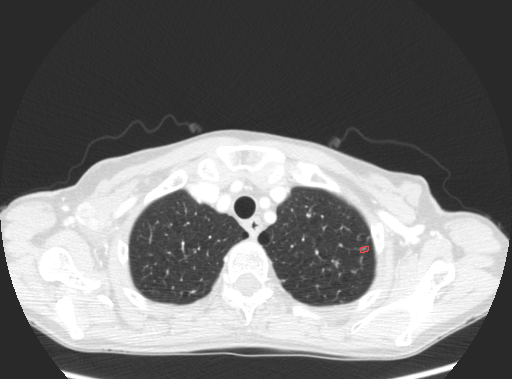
CT of the lungs with intravenous contrast, axial image, lung window (level -550, width 1400 HU).
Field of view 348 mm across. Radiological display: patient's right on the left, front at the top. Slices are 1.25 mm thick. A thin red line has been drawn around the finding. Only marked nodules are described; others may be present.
A lung nodule is seen in the left upper lung, peripheral; it measures about 5 x 3 mm on this slice. Distance to the pleura is about 4 mm.